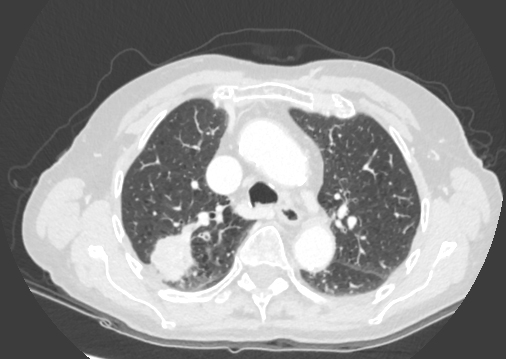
CT of the chest, axial slice, lung window.
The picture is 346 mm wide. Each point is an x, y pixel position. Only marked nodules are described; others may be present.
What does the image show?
Solid mass in the upper zone of the right lung, posteriorly, about 42 x 28 mm.
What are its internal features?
It is of uniform soft-tissue density and hides the vessels within it.
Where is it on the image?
Position: (172, 257).
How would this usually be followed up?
A lung mass over 3 cm is treated as cancer until proven otherwise and usually needs PET/CT and tissue sampling.